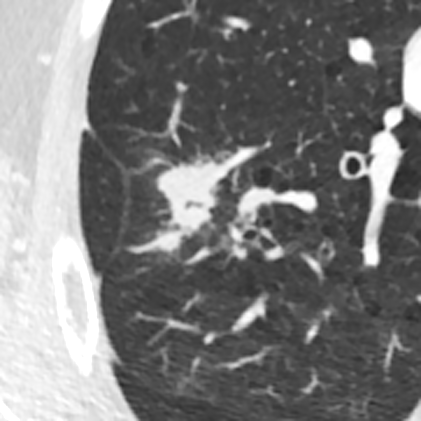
CT of the chest, series of seven magnified axial images, cranial to caudal, lung window.
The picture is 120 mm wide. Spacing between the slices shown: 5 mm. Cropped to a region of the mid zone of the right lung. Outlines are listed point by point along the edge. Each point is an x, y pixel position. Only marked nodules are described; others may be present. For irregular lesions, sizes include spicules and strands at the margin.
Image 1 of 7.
Solid nodule in the right mid lung, about 20 by 18 mm. Its outline runs through (212, 163) (203, 167) (182, 167) (161, 177) (161, 187) (172, 201) (177, 222) (196, 227) (208, 217) (206, 208) (213, 203) (208, 190) (220, 175) (220, 169).
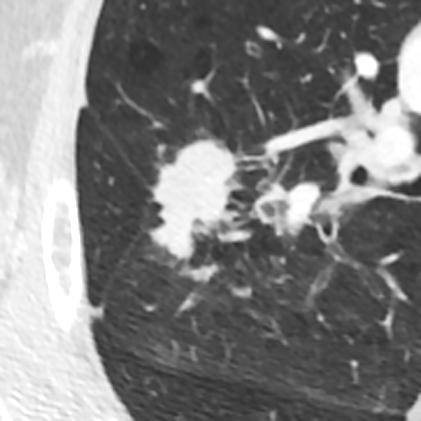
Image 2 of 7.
Solid lung mass in the right mid lung, about 34 by 21 mm. Its outline runs through (208, 142) (183, 151) (163, 170) (156, 189) (167, 222) (154, 236) (178, 255) (190, 249) (194, 218) (208, 222) (224, 214) (223, 182) (234, 166) (229, 154).
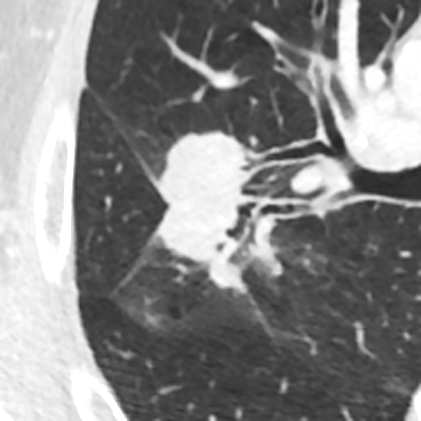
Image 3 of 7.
This slice shows an irregularly shaped solid lung mass of about 46 by 30 mm in the right mid zone. It is dense throughout, with no ground-glass part. Its edge follows (191, 135) (158, 185) (170, 204) (158, 233) (240, 287) (225, 229) (249, 198) (243, 152) (220, 133).
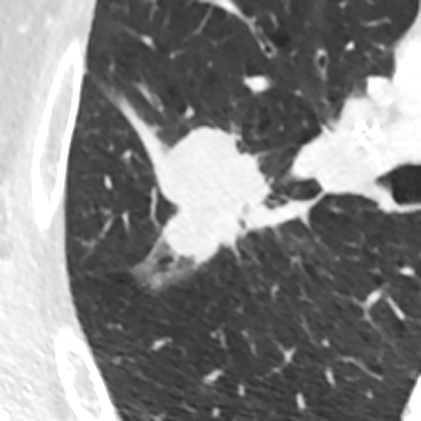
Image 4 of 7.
A solid lung mass is seen in the mid zone of the right lung; it measures about 47 by 34 mm on this slice. Outline: (131, 115) (164, 193) (181, 210) (165, 229) (172, 247) (199, 261) (220, 241) (231, 243) (241, 208) (266, 192) (255, 159) (235, 151) (233, 135) (208, 128) (165, 155).
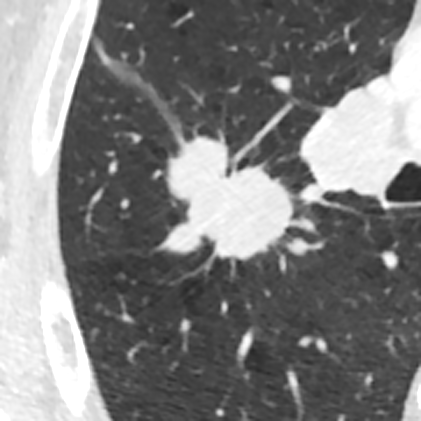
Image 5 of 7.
This slice shows a solid lung mass of about 38 by 33 mm in the right mid lung. Outline: (187, 144) (170, 182) (191, 199) (191, 221) (169, 246) (187, 250) (206, 232) (218, 253) (243, 257) (282, 232) (290, 206) (257, 167) (226, 179) (221, 144).
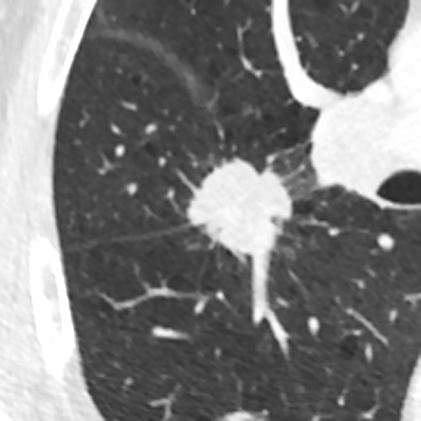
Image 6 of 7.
This slice shows a solid nodule of about 29 by 27 mm in the right mid lung. Outline: (224, 165) (196, 191) (189, 213) (211, 232) (219, 227) (232, 249) (264, 252) (275, 229) (269, 217) (287, 215) (290, 201) (270, 172).
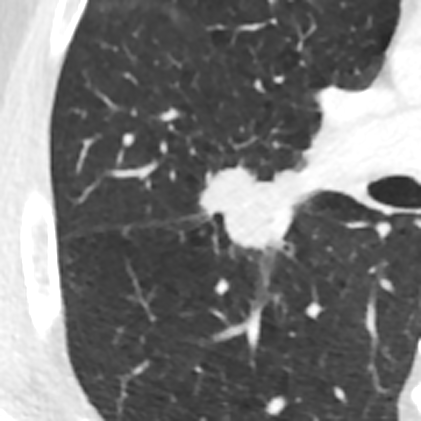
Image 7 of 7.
This slice shows a solid nodule of about 30 by 24 mm in the mid zone of the right lung. Its outline runs through (209, 183) (203, 204) (210, 213) (224, 213) (233, 238) (250, 248) (285, 238) (294, 209) (304, 200) (301, 177) (293, 172) (277, 175) (270, 186) (257, 184) (245, 170) (229, 170).
IMPRESSION: Solid lung mass in the mid zone of the right lung, up to 47 mm on these images.